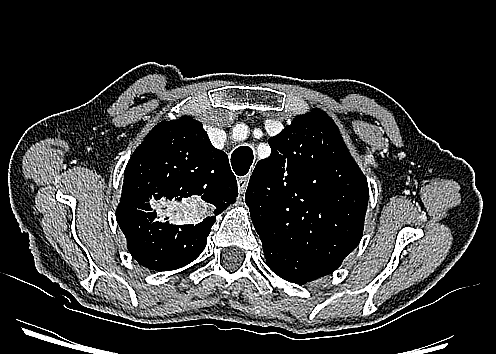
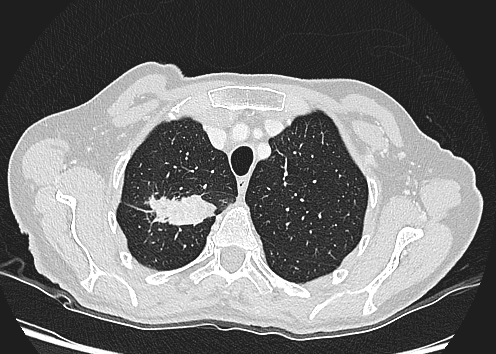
Thoracic CT, axial image, shown in a soft-tissue window and a lung window.
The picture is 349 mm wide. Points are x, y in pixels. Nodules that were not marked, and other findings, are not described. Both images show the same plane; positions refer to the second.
On this image: There is a solid mass in the right upper lobe, measuring about 49 x 23 mm. It is of uniform soft-tissue density and hides the vessels within it. Position: (194, 210).
IMPRESSION: Right upper lobe: solid mass, 49 mm.